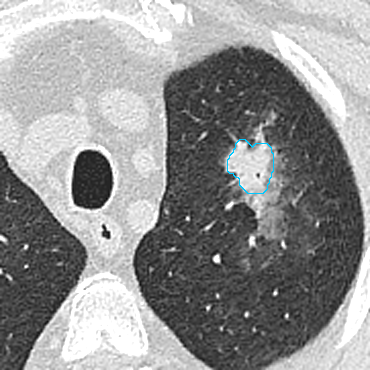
CT of the chest, targeted axial image, lung window settings.
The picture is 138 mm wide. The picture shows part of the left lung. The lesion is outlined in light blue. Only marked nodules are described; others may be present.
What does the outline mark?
A solid nodule is seen in the left lung; it measures about 21 by 17 mm on this slice.